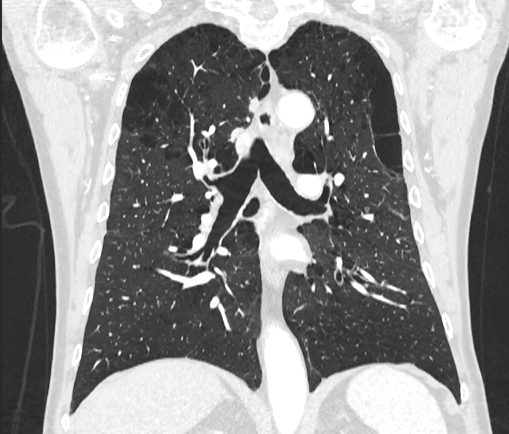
CT of the chest with intravenous contrast, coronal reconstruction, lung window (level -550, width 1400 HU).
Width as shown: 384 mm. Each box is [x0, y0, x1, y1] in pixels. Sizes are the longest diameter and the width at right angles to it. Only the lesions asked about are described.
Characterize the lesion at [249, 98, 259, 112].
Solid pulmonary nodule, about 1.2 x 0.7 cm. It is of uniform soft-tissue density and hides the vessels within it.
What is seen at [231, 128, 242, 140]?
Solid pulmonary nodule in the right upper lobe, about 1.2 x 0.6 cm.